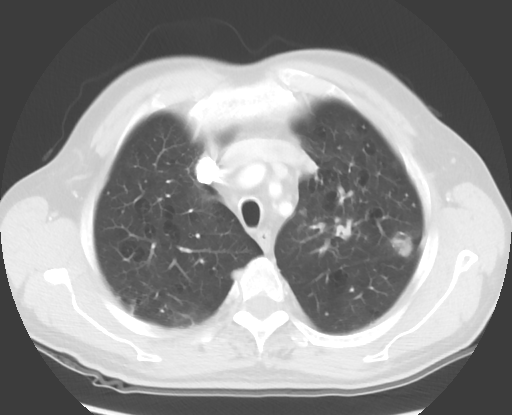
Thoracic CT, contrast-enhanced, axial slice at the level of the upper lung zones, lung window settings.
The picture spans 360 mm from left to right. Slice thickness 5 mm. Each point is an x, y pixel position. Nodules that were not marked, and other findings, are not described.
FINDINGS: There are two pulmonary nodules on this slice. (1) Solid nodule, 10 x 5 mm, in the right upper zone, posterior, at (234, 273). (2) 17 x 16 mm solid nodule in the upper zone of the left lung, at (403, 246).
IMPRESSION: Multiple pulmonary nodules in both lungs, up to 17 mm here.